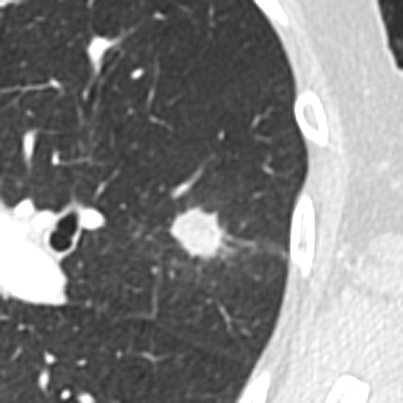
Chest CT, magnified axial image, lung window (level -550, width 1400 HU).
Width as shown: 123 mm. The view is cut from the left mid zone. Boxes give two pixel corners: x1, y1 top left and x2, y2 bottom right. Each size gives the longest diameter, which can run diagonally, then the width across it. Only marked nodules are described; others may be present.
On this image: A solid pulmonary nodule is seen in the mid zone of the left lung, away from the chest wall; it measures about 17 x 16 mm on this slice. It lies within x1=171 y1=207 x2=223 y2=262.